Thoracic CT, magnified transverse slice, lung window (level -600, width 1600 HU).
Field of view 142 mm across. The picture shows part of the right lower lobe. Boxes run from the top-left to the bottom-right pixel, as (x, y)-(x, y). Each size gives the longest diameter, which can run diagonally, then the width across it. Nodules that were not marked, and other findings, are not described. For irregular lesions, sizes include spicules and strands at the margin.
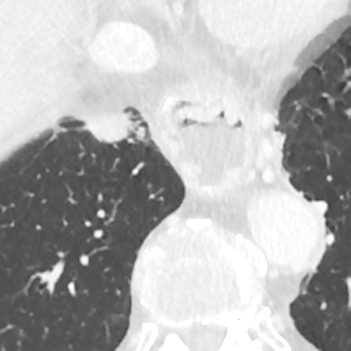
- Findings: An irregular nodule or cluster of touching nodules is seen in the right lower lobe; it measures about 30 by 15 mm on this slice.
- Appearance: It is of uniform soft-tissue density and hides the vessels within it.
- Position: Its bounding box is (75, 110)-(144, 143).